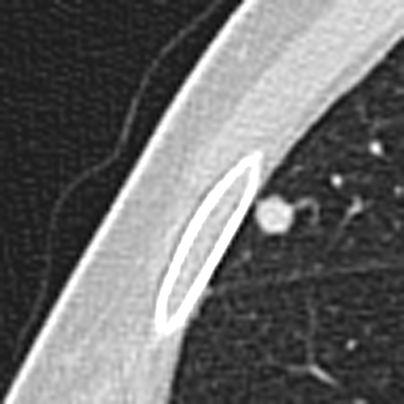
CT of the chest, magnified axial slice, lung window (level -450, width 1500 HU).
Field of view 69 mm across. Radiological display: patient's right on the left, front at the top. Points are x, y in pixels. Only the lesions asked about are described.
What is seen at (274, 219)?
Solid nodule in the lung, in contact with the chest wall pleura, about 7 mm.